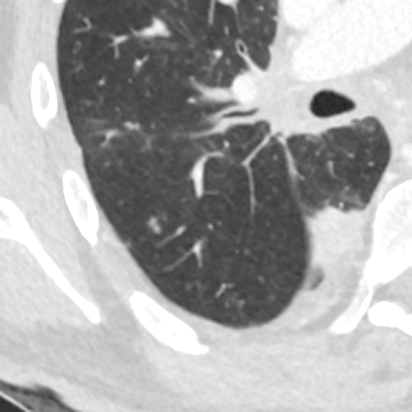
Chest CT, series of six enlarged axial images, cranial to caudal, lung window (level -500, width 1500 HU).
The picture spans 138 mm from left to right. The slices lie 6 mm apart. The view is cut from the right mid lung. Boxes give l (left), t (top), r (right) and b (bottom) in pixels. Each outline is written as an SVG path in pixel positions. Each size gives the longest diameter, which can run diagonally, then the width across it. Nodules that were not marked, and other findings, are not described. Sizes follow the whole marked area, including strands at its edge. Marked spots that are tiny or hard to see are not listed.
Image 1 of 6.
There is a group of merging nodules or irregular mass in the right mid zone, measuring about 47 x 23 mm. Outline: M364 211H326L308 220L306 231L311 242L313 260L325 272V278L313 292L299 294L279 322L314 314L334 299L345 279L349 261L359 245Z.
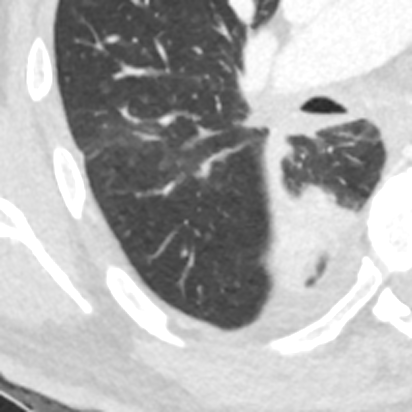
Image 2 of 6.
A group of merging nodules or irregular mass is seen in the mid zone of the right lung; it measures about 78 x 37 mm on this slice. It lies within l=243, t=93, r=359, b=326.
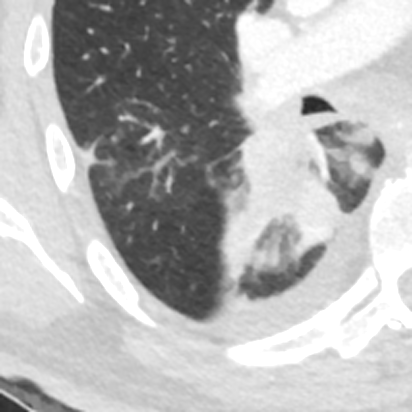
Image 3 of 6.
An irregular mass or group of merging nodules is seen in the right mid lung; it measures about 77 x 60 mm on this slice. It lies within l=214, t=91, r=359, b=316.
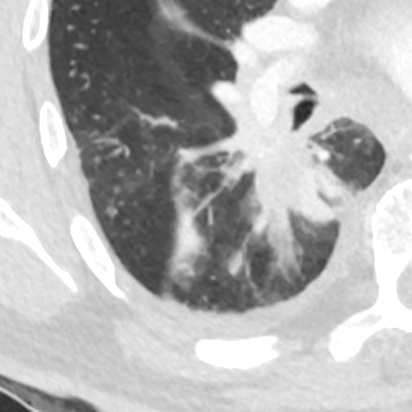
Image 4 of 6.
There is a group of merging nodules or irregular mass in the right mid lung, measuring about 58 x 47 mm. Its outline runs through M284 100L272 128L233 110L224 146L236 160L213 176L231 185L255 173L251 229L267 226L265 249L291 274L293 216L332 218L353 187L312 154Z.
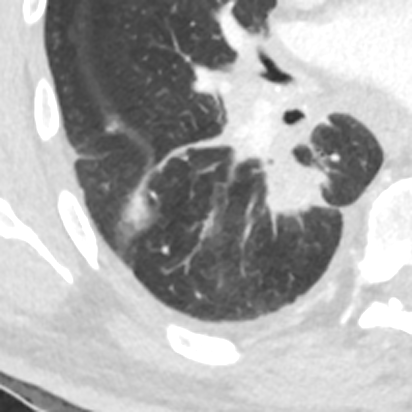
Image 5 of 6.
A solid nodule is seen in the mid zone of the right lung; it measures about 24 x 19 mm on this slice. Position: l=265, t=155, r=328, b=216.
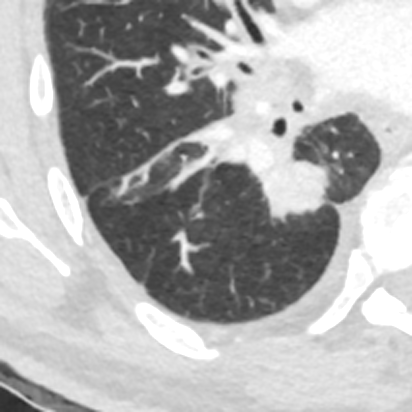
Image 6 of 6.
A solid nodule is seen in the mid zone of the right lung; it measures about 23 x 19 mm on this slice. It lies within l=267, t=160, r=326, b=216.
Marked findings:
Solid mass in the right mid lung, up to 78 mm on these images.